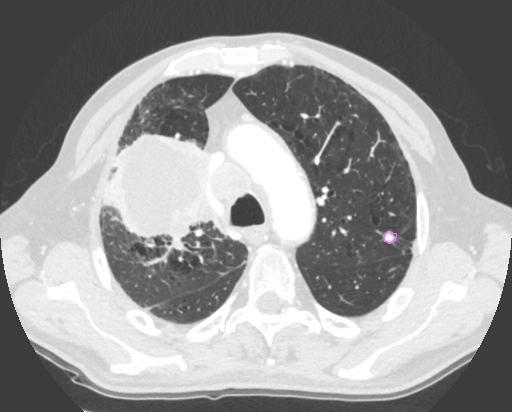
CT of the lungs with intravenous contrast, axial slice, lung window.
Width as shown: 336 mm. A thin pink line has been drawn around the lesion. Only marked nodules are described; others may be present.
- Findings: There is a solid nodule in the left upper zone, measuring about 8 by 6 mm.
- Appearance: It is dense throughout, with no ground-glass part.